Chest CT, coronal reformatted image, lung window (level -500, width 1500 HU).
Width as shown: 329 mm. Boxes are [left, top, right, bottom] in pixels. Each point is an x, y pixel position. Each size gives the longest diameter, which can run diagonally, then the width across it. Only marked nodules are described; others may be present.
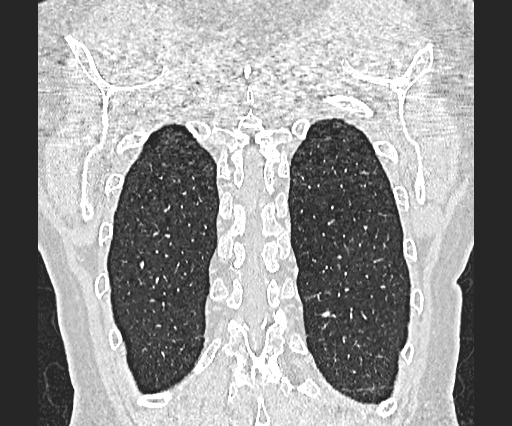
FINDINGS: There are three pulmonary nodules on this plane. (1) 0.5 x 0.3 cm solid nodule in the left lower lobe, within [323, 313, 330, 316]. (2) Nodule, 0.4 x 0.4 cm, in the left lower lobe, at (339, 257). (3) Nodule, 0.3 x 0.2 cm, in the left lower zone, at (383, 287).
Impression: Three pulmonary nodules in the left lung, the largest 0.5 cm on this plane.